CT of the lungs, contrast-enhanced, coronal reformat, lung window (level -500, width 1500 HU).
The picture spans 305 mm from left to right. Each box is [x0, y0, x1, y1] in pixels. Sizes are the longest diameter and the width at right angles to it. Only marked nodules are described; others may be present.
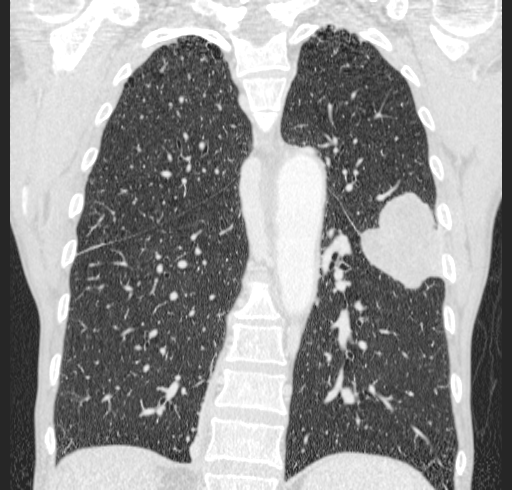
On this image: A solid mass is seen in the mid zone of the left lung; it measures about 5.9 x 5.0 cm on this plane. Location on the image: [361, 191, 445, 289].
Summary: 5.9 cm solid mass in the left mid zone.